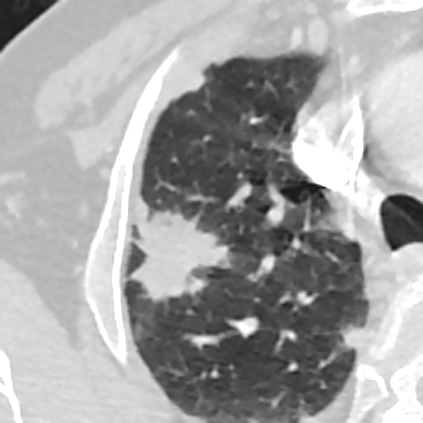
Thoracic CT, magnified axial slice, lung window.
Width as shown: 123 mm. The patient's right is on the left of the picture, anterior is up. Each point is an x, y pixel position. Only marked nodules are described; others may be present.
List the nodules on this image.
This slice shows two pulmonary lesions. (1) 3.5 x 2.9 cm solid mass, at (173, 248). (2) Solid nodule, 0.8 x 0.6 cm, at (352, 338).